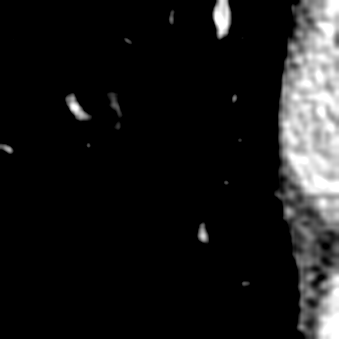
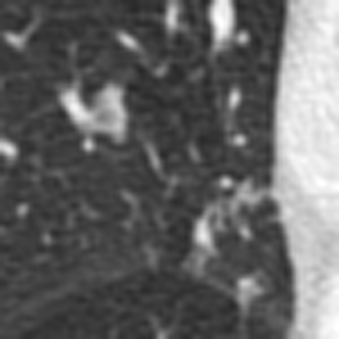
CT of the lungs, axial image, magnified, shown in a soft-tissue window and a lung window.
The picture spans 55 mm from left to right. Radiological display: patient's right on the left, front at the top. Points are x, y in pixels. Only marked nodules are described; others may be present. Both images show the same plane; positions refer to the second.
This slice shows two pulmonary nodules. (1) 9 by 6 mm solid nodule, surrounded by aerated lung, at (112, 118). (2) 6 by 4 mm solid nodule, at (203, 247).